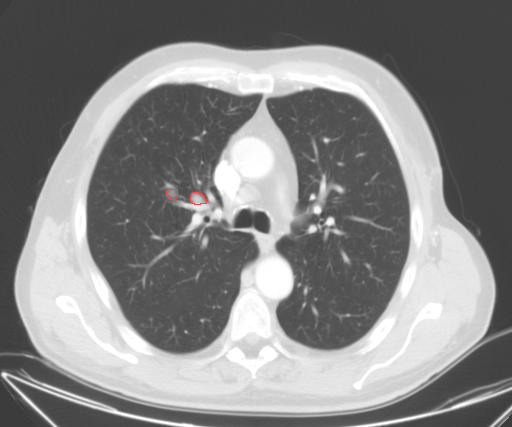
Chest CT with intravenous contrast, transverse slice, lung window (level -600, width 1600 HU).
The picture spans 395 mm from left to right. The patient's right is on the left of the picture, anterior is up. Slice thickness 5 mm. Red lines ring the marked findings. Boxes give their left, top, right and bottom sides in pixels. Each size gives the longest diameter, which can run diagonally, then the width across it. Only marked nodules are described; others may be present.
{"findings": "Two nodules are seen on this slice. (1) Nodule, 0.8 x 0.7 cm, in the right upper lobe, within left=167, top=190, right=176, bottom=198. (2) Nodule, 1.2 x 0.8 cm, in the right lung, within left=191, top=193, right=205, bottom=203.", "impression": "Two pulmonary nodules in the right lung, the largest 1.2 cm on this slice."}